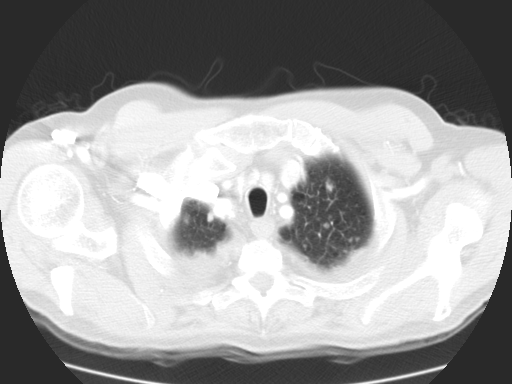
Chest CT, six axial slices from top to bottom, lung window.
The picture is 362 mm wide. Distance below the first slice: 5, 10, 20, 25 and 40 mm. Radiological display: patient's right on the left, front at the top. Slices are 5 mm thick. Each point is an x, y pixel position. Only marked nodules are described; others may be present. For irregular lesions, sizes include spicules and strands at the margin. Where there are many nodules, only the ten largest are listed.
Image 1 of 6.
This slice shows four pulmonary nodules. (1) Nodule, 7 by 4 mm, in the right upper lung, at (187, 219). (2) 7 mm nodule in the right upper lung, abutting the mediastinal or hilar structures, at (210, 218). (3) 4 mm nodule in the left upper lung, surrounded by aerated lung, at (326, 225). (4) 6 mm nodule in the upper zone of the left lung, anteriorly, at (329, 186).
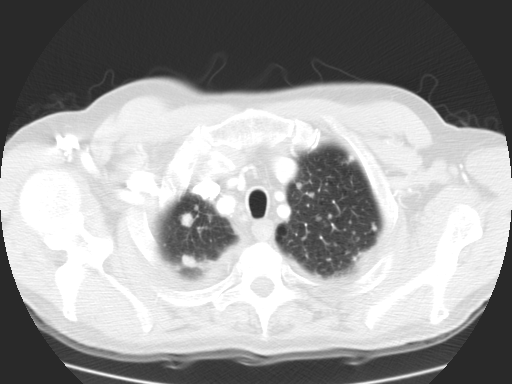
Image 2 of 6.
This slice shows at least seven nodules. (1) Nodule, 11 by 9 mm, in the right upper lung, subpleural, at (188, 218). (2) Irregular nodule or cluster of touching nodules, 12 by 9 mm, in the upper zone of the right lung, posteriorly, at (187, 260). (3) Nodule, 4 mm, in the right upper zone, anterior, peripheral, at (197, 207). (4) Nodule, 5 mm, in the left upper lung, at (299, 185). (5) 4 mm nodule in the left upper lung, surrounded by aerated lung, at (312, 195). (6) 4 mm nodule in the left upper lung, away from the chest wall, at (318, 218). (7) Nodule, 4 mm, in the left upper lung, close to the pleura, at (374, 227).
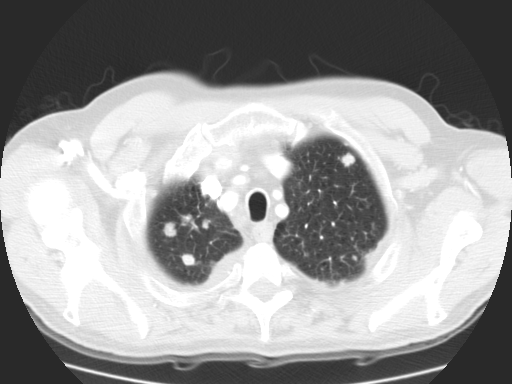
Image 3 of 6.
At least six nodules are seen on this slice. (1) Nodule, 8 mm, in the right upper lung, at (170, 230). (2) Nodule, 9 by 6 mm, in the right upper lung, subpleural, at (186, 219). (3) 10 by 7 mm nodule in the right upper lung, posterior, at (188, 259). (4) 6 by 4 mm cluster of touching nodules or irregular nodule in the right upper zone, peripheral, at (194, 225). (5) 7 by 5 mm cluster of touching nodules or irregular nodule in the right upper lung, away from the chest wall, at (206, 225). (6) 11 by 9 mm nodule in the left upper lung, anterior, subpleural, at (348, 159).
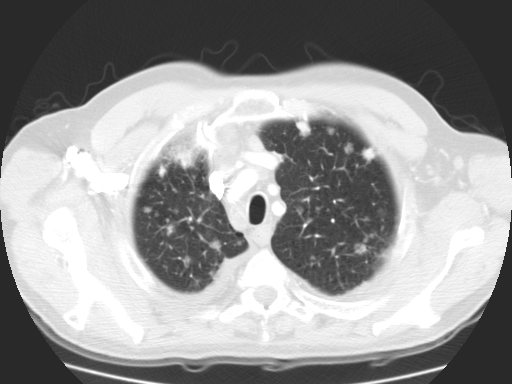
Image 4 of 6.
11 nodules are seen on this slice. (1) 6 by 4 mm nodule in the right upper zone, abutting the pleura, at (146, 209). (2) 10 by 6 mm nodule in the right upper zone, anteriorly, at (162, 170). (3) 4 mm nodule in the right upper lung, at (167, 218). (4) 8 by 4 mm nodule in the right upper zone, at (169, 229). (5) Nodule, 8 by 6 mm, in the right upper zone, posteriorly, at (187, 259). (6) 8 by 6 mm nodule in the right upper lung, at (215, 244). (7) 4 mm nodule in the upper zone of the left lung, anteriorly, close to the pleura, at (331, 132). (8) 8 by 5 mm nodule in the left upper zone, anteriorly, at (349, 149). (9) 10 by 9 mm nodule in the upper zone of the left lung, posteriorly, at (360, 249). (10) Nodule, 9 mm, in the left upper lung, anteriorly, peripheral, at (369, 155).
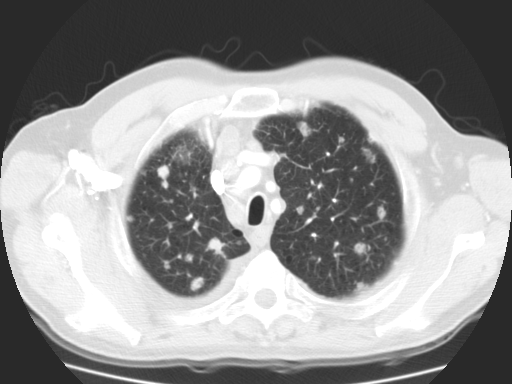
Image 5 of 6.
This slice shows at least 11 nodules. (1) Nodule, 5 mm, in the right upper zone, peripheral, at (131, 218). (2) Irregular nodule or cluster of touching nodules, 17 by 7 mm, in the right upper lung, anterior, at (164, 171). (3) 6 mm nodule in the upper zone of the right lung, posterior, at (190, 257). (4) 12 by 8 mm nodule in the right upper lung, posteriorly, close to the pleura, at (197, 284). (5) 12 by 11 mm nodule in the right upper lung, at (216, 245). (6) Nodule, 7 mm, in the upper zone of the left lung, at (301, 209). (7) Nodule, 9 by 7 mm, in the upper zone of the left lung, posterior, at (359, 249). (8) 6 mm nodule in the left upper lung, posterior, in contact with the chest wall pleura, at (361, 285). (9) 13 by 7 mm nodule in the left upper lung, anterior, peripheral, at (370, 157). (10) Nodule, 10 by 6 mm, in the left upper zone, at (381, 211).
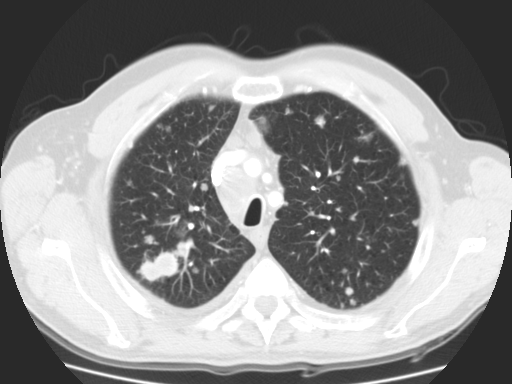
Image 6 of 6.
Numerous pulmonary lesions are seen on this slice. (1) Nodule, 7 mm, in the right upper zone, away from the chest wall, at (150, 240). (2) 45 by 20 mm irregular mass or group of merging nodules in the upper zone of the right lung, posteriorly, subpleural, at (167, 264). (3) Nodule, 5 mm, in the right upper zone, posterior, surrounded by aerated lung, at (196, 269). (4) Nodule, 7 by 5 mm, in the upper zone of the right lung, at (204, 187). (5) 7 mm nodule, anterior, at (288, 112). (6) Nodule, 10 by 7 mm, in the upper zone of the left lung, anterior, away from the chest wall, at (321, 121). (7) Nodule, 8 mm, in the left upper zone, posteriorly, peripheral, at (349, 291). (8) Nodule, 6 mm, in the left upper lung, posterior, at (352, 302). (9) 8 by 5 mm nodule in the left upper lung, at (402, 163). (10) 7 mm nodule in the upper zone of the left lung, in contact with the chest wall pleura, at (416, 222).
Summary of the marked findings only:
Multiple pulmonary lesions in both lungs.